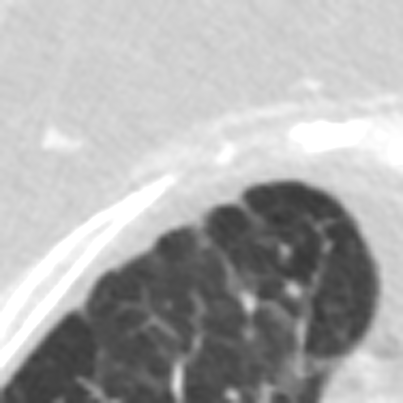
CT of the chest, targeted axial slice, lung window.
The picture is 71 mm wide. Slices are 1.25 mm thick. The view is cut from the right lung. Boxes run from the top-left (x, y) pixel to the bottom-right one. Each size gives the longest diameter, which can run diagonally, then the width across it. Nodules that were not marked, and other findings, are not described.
{"findings": "Two nodules are seen on this slice. (1) 3 mm nodule in the right lung, within (283, 249) to (293, 267). (2) Nodule, 3 mm, in the right lung, within (287, 283) to (302, 299).", "impression": "Multiple pulmonary nodules, up to 3 mm here."}